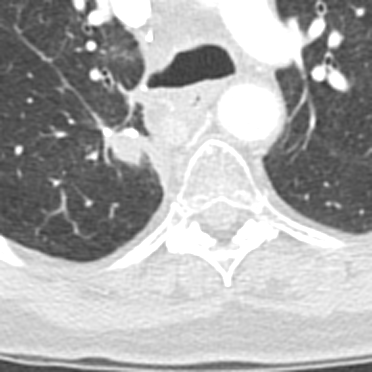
CT of the chest, series of seven enlarged axial images, cranial to caudal, lung window (level -600, width 1600 HU).
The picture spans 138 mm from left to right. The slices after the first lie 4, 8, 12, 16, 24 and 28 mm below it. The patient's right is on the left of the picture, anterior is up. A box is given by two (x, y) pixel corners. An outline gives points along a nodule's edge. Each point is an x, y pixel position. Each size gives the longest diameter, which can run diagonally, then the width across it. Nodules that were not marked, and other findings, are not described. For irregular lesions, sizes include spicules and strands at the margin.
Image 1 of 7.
Solid mass in the lung, about 2.8 x 1.4 cm. Outline: (113, 136) (109, 145) (113, 147) (115, 157) (138, 166) (139, 158) (143, 153) (165, 190) (168, 185) (168, 161) (152, 147) (147, 136) (135, 138) (122, 134).
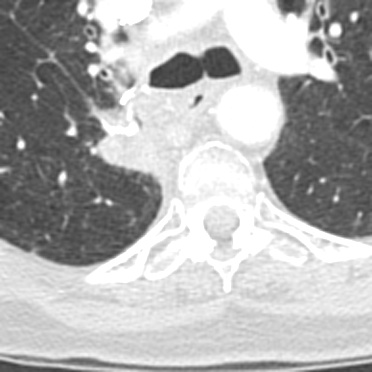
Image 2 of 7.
Solid mass in the lung, about 2.9 x 1.5 cm. Location on the image: (98, 136)-(166, 185).
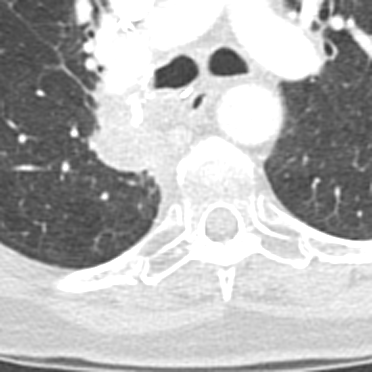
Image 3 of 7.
There is a solid mass in the lung, measuring about 3.1 x 2.0 cm. Position: (94, 125)-(166, 186).
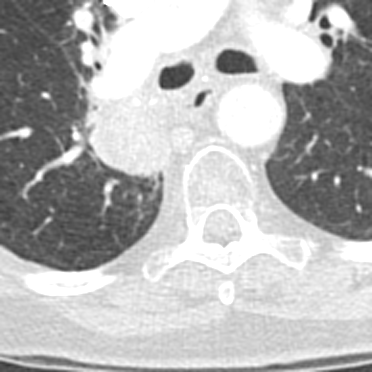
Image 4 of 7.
This slice shows a solid mass of about 3.1 x 2.3 cm in the lung, against the mediastinum or hilum. It is dense throughout, with no ground-glass part. Its bounding box is (92, 109)-(170, 175).
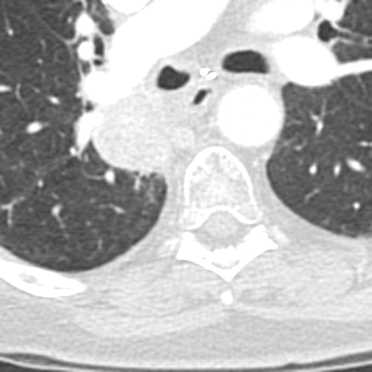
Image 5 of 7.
Solid mass in the lung, against the mediastinum or hilum, about 3.1 x 2.6 cm. Position: (96, 94)-(170, 172).
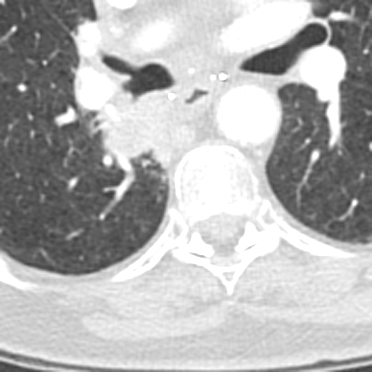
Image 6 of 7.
This slice shows a solid mass of about 2.2 x 1.8 cm in the lung. Position: (107, 109)-(162, 158).
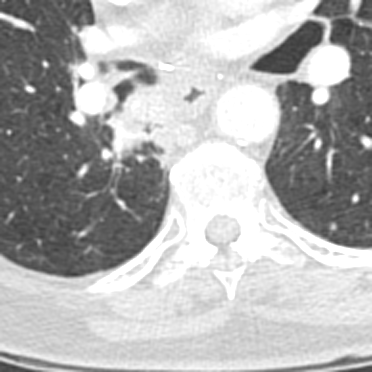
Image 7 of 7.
There is a solid mass in the lung, measuring about 1.4 x 1.2 cm. Position: (127, 96)-(164, 124).
Impression: Solid mass in the lung, up to 3.1 cm on these images.